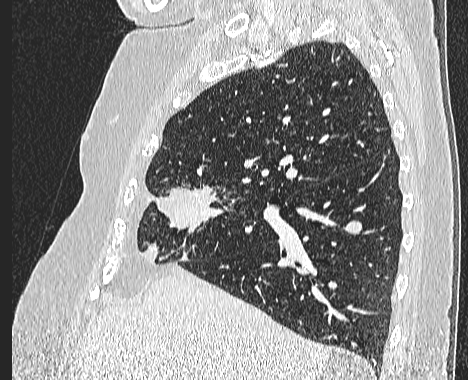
Thoracic CT, contrast-enhanced, sagittal reconstruction, lung window.
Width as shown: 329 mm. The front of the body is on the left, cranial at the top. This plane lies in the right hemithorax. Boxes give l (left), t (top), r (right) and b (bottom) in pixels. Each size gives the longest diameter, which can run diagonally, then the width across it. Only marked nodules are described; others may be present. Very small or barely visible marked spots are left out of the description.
FINDINGS: Oval solid pulmonary nodule in the right lung, posteriorly, about 12 by 9 mm. It is dense throughout, with no ground-glass part. It lies within l=346, t=222, r=361, b=233.
Conclusion: Solid pulmonary nodule in the right lung, 12 mm.